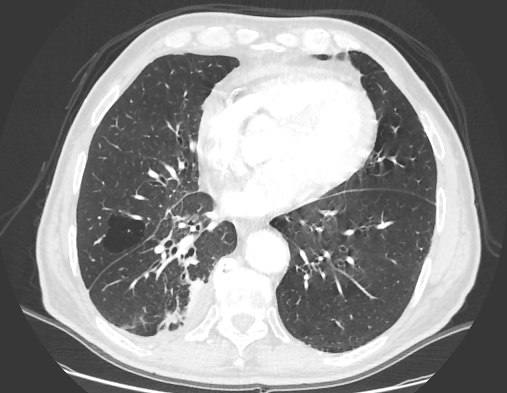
Chest CT, four axial slices from top to bottom, lung window settings.
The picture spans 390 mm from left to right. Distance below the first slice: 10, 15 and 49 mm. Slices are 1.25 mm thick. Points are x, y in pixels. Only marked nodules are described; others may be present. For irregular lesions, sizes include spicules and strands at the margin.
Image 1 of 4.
This slice shows a solid mass of about 58 x 26 mm in the right lower lobe, posteriorly. It lies at (200, 293).
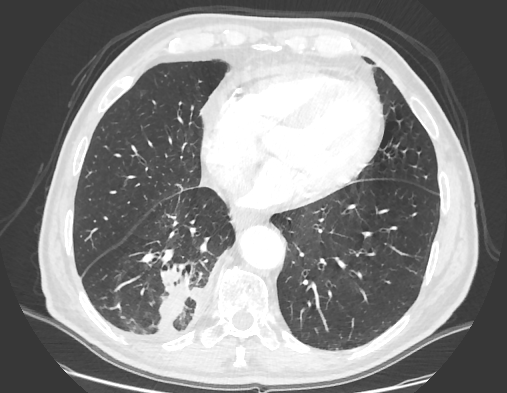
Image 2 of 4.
At this level it is about 50 x 22 mm. Location on the image: (172, 306).
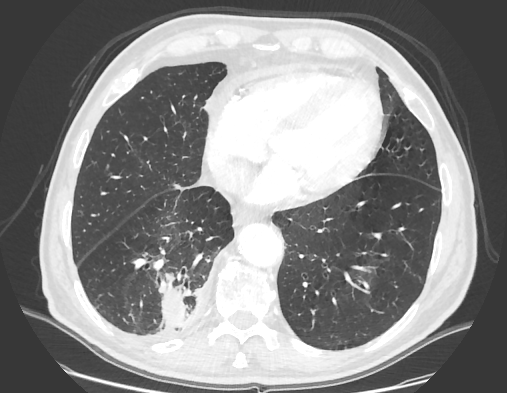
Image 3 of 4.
It measures about 32 x 20 mm on this slice. It is larger on the slices above. It lies at (174, 311).
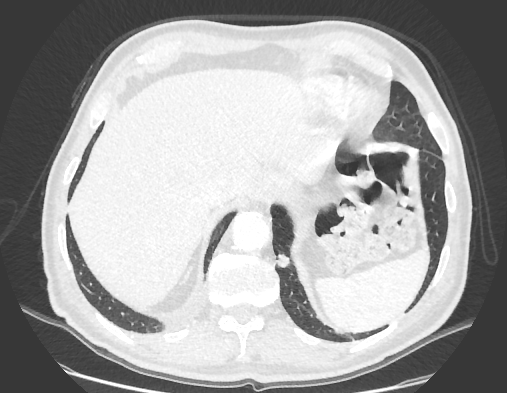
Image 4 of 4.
No nodule is recorded at this level.
IMPRESSION: Solid mass in the right lower lobe, up to 58 mm on these images.